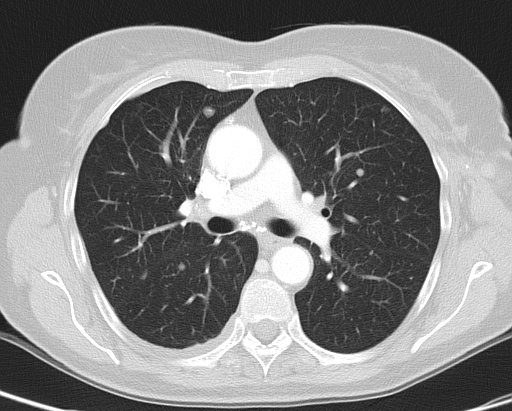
Chest CT with intravenous contrast, axial slice through the mid lungs, lung window.
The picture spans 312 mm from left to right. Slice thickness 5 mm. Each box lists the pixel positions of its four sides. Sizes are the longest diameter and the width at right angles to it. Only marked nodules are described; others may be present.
Three nodules are seen on this slice. (1) 6 mm nodule in the mid zone of the right lung, away from the chest wall, within left=178, top=263, right=185, bottom=271. (2) Nodule, 7 mm, in the right mid zone, anterior, within left=204, top=107, right=215, bottom=117. (3) 6 mm nodule in the left mid lung, surrounded by aerated lung, within left=356, top=168, right=364, bottom=176.